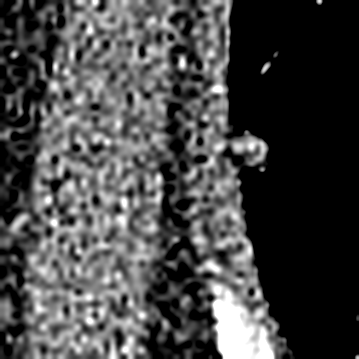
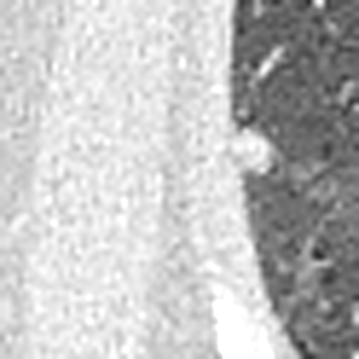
CT of the lungs, multiplanar views of a nodule.
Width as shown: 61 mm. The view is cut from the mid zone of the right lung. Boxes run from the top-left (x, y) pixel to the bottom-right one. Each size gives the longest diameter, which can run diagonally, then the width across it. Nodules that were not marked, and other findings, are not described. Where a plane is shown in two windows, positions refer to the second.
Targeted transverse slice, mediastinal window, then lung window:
There is an ovoid solid nodule in the right mid lung, against the costal pleura, measuring about 8 by 6 mm. It is of uniform soft-tissue density and hides the vessels within it. Its bounding box is (237, 128) to (277, 173).
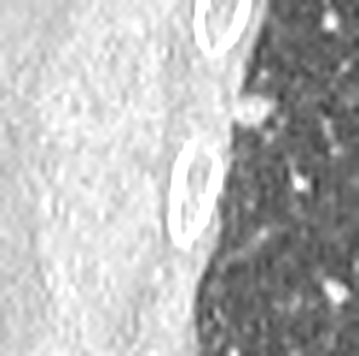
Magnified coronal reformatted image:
This plane shows a solid nodule of about 7 mm in the right mid zone. It lies within (240, 95) to (275, 130).
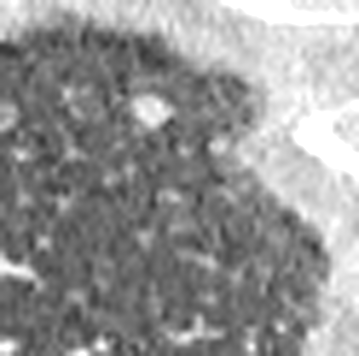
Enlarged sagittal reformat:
This plane shows a solid nodule of about 7 mm in the right mid zone. Its bounding box is (131, 95) to (170, 129).
IMPRESSION: Solid nodule in the mid zone of the right lung. It measures 8 by 6 mm on its widest slice and 6 mm from top to bottom, volume about 170 mm³.